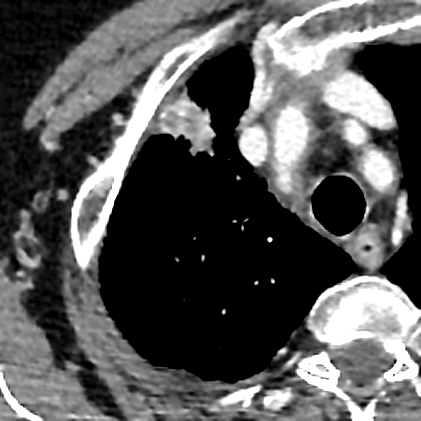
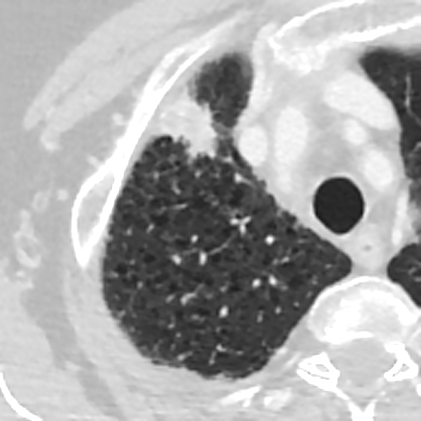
CT of the lungs, multiplanar views of a lesion.
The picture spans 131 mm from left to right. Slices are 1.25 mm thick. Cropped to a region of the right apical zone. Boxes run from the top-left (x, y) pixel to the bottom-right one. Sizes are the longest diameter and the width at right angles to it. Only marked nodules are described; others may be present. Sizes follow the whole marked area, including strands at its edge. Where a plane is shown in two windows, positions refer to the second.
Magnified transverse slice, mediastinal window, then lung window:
A lesion is seen in the right apical lung; it measures about 2.2 x 1.7 cm on this slice. Position: (159, 90) to (215, 155).
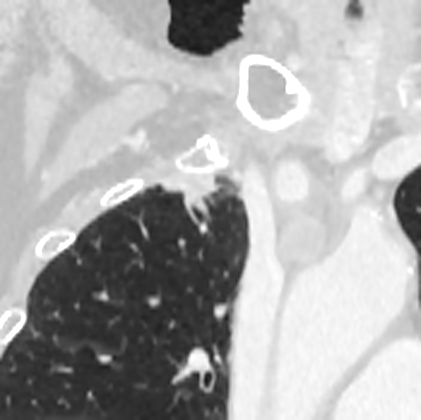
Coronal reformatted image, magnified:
Lesion in the right apical zone, about 1.7 x 1.4 cm. Position: (161, 172) to (215, 211).
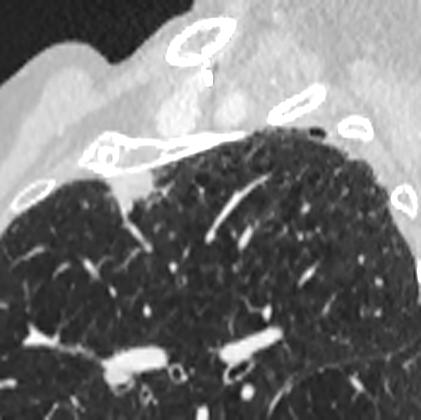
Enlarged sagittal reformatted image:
A lesion is seen in the apical zone of the right lung; it measures about 1.4 x 1.3 cm on this plane. Position: (108, 172) to (153, 211).
Impression: Lesion in the right apical zone, up to 2.2 cm on these images.